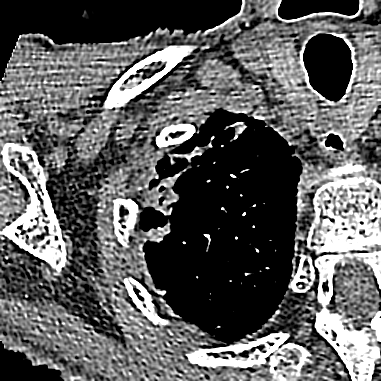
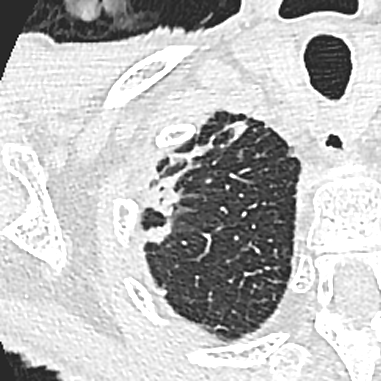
Chest CT, several views of one lesion.
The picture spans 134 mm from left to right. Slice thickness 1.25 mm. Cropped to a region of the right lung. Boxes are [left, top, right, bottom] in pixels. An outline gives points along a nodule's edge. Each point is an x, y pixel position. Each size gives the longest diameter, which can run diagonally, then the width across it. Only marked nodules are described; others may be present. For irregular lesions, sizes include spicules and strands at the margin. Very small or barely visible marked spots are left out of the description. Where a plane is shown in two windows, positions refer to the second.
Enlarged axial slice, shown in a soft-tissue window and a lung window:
There is a group of merging nodules or irregular mass in the right lung, in contact with the chest wall pleura, measuring about 5.5 x 1.9 cm. It is of soft-tissue attenuation, about 20 HU. Its bounding box is [143, 121, 248, 246].
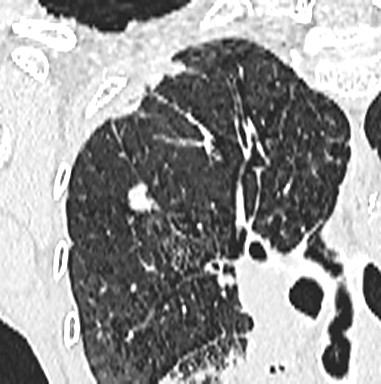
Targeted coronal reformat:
This plane shows a band-like opacity of about 3.9 x 0.9 cm in the right lung. Its edge follows 185,62 170,60 149,71 146,78 136,79 109,100 97,127 102,127 106,120 128,116 146,98 148,88 155,88 164,77 176,77 186,70.
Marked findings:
Solid lesion in the right lung. It has a volume of about 5.1 mL and a craniocaudal extent of 28 mm.